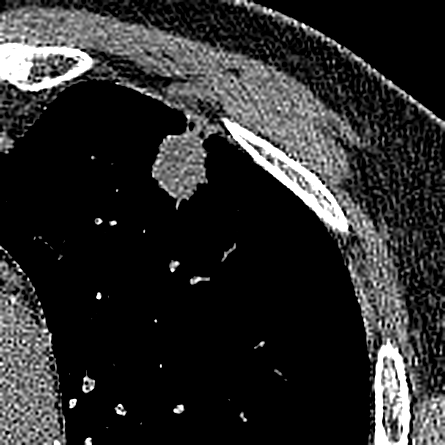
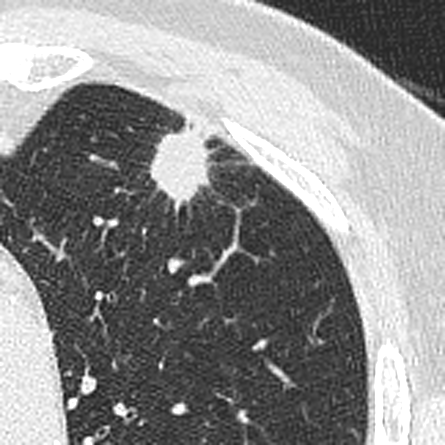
CT of the lungs, enlarged transverse slice, mediastinal window, then lung window.
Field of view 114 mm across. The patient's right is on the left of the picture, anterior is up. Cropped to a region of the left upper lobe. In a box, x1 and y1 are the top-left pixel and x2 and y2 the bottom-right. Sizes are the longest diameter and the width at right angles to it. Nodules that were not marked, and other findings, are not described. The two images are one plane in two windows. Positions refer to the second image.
FINDINGS: This slice shows a solid pulmonary nodule of about 24 by 17 mm in the left upper lobe, in contact with the chest wall pleura. It is dense throughout, with no ground-glass part. Its bounding box is x1=149 y1=118 x2=219 y2=210.
Conclusion: Solid pulmonary nodule in the left upper lobe, 24 mm.